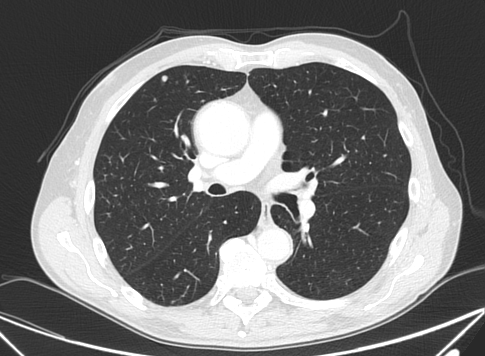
Chest CT, transverse slice, lung window settings.
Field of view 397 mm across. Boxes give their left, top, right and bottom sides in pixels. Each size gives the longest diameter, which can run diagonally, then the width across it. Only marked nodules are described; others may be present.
On this image: A nodule is seen in the mid zone of the right lung, anterior, subpleural; it measures about 7 mm on this slice. Location on the image: left=161, top=75, right=168, bottom=81.
Summary: Nodule in the right mid zone, 7 mm.